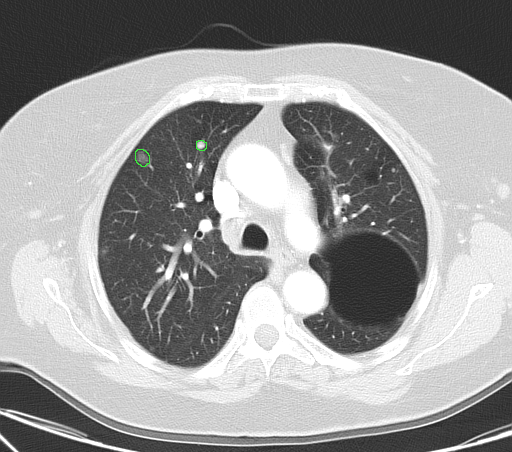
Chest CT, contrast-enhanced, axial slice at the level of the upper lung zones, lung window.
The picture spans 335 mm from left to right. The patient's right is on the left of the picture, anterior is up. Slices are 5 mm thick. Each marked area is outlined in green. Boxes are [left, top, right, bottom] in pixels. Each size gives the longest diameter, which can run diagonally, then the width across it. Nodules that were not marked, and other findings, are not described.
On this image: Two nodules are seen on this slice. (1) Nodule, 1.1 x 0.8 cm, in the upper zone of the right lung, anterior, subpleural, within [136, 150, 148, 165]. (2) Nodule, 0.6 x 0.6 cm, in the right upper zone, anteriorly, away from the chest wall, within [197, 141, 205, 149].
Impression: Multiple pulmonary nodules in the right lung, up to 1.1 cm here.